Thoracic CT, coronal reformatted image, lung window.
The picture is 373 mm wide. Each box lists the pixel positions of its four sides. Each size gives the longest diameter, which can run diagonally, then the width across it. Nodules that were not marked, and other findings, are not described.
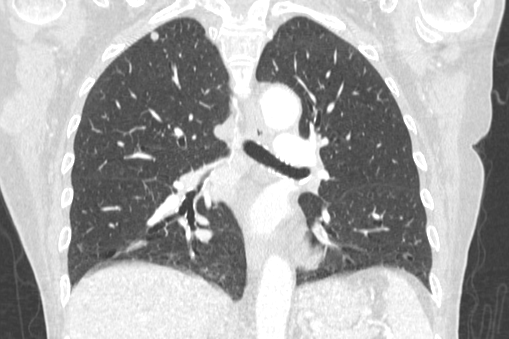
FINDINGS: Solid nodule in the right upper lobe, about 8 mm. Location on the image: left=150, top=31, right=158, bottom=41.
Conclusion: Solid nodule in the right upper lobe, 8 mm.